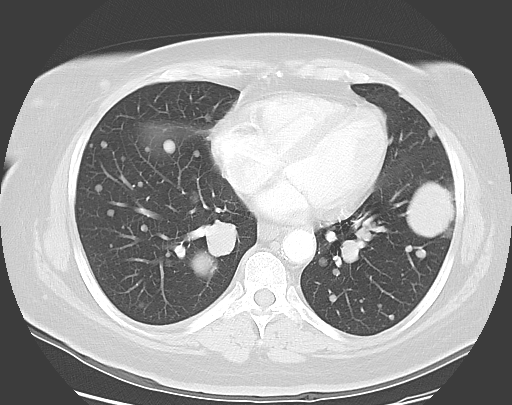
CT of the lungs, transverse slice, lung window settings.
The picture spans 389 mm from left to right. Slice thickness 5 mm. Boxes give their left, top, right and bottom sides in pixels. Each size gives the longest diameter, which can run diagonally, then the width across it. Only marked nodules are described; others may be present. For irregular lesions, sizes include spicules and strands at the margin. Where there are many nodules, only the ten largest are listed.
This slice shows many lesions. (1) Nodule, 0.7 x 0.6 cm, in the right lower lung, away from the chest wall, within left=95, top=184, right=102, bottom=191. (2) Nodule, 0.7 x 0.6 cm, in the right lower zone, surrounded by aerated lung, within left=141, top=224, right=147, bottom=232. (3) 1.2 x 1.0 cm nodule in the lower zone of the right lung, anterior, away from the chest wall, within left=163, top=139, right=175, bottom=153. (4) 0.7 x 0.6 cm nodule in the lower zone of the right lung, anteriorly, within left=204, top=115, right=211, bottom=122. (5) 4.8 x 2.6 cm solid mass in the right lung, within left=190, top=224, right=237, bottom=279. (6) Nodule, 0.8 x 0.7 cm, in the left lower lung, within left=318, top=258, right=328, bottom=266. (7) 2.9 x 1.8 cm cluster of touching nodules or irregular nodule in the lower zone of the left lung, surrounded by aerated lung, within left=340, top=233, right=373, bottom=262. (8) Nodule, 0.9 x 0.9 cm, in the lower zone of the left lung, within left=416, top=249, right=427, bottom=259. (9) 4.6 x 3.7 cm solid mass in the left lung, abutting the pleura, within left=405, top=180, right=455, bottom=238. (10) Nodule, 0.8 x 0.6 cm, in the left lung, anterior, against the costal pleura, within left=429, top=129, right=435, bottom=139.